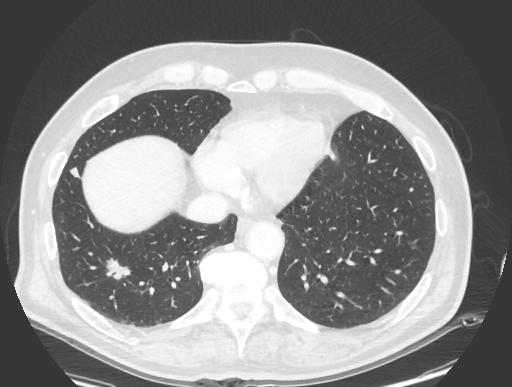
CT of the chest, an overview slice, then enlarged views.
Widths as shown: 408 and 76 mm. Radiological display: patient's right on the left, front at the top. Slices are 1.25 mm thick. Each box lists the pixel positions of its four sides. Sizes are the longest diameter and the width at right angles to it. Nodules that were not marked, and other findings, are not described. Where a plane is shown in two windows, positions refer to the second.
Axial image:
This slice shows a solid nodule of about 18 x 14 mm in the right lung, posterior, away from the chest wall. It lies within left=107, top=259, right=126, bottom=279.
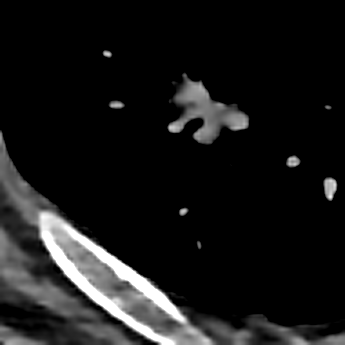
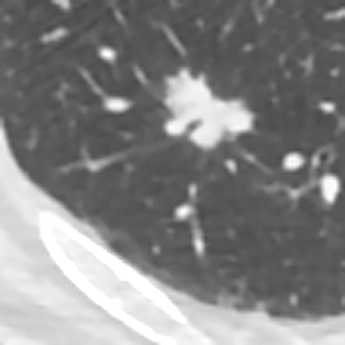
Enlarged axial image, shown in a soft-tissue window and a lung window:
This slice shows a solid nodule of about 18 x 14 mm in the lung, away from the chest wall. It is of uniform soft-tissue density and hides the vessels within it. Position: left=167, top=73, right=238, bottom=148.
Conclusion: Solid nodule in the right lung, up to 18 mm on these images.